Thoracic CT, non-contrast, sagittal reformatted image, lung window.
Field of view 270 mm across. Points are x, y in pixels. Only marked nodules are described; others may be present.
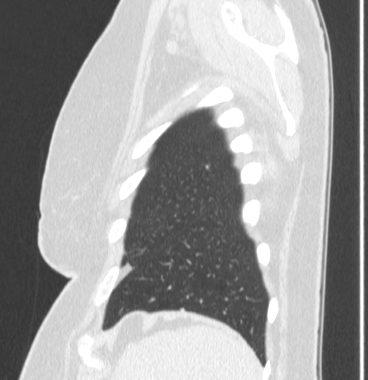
A nodule is seen in the mid lung; it measures about 3 mm on this plane. It lies at (207, 167).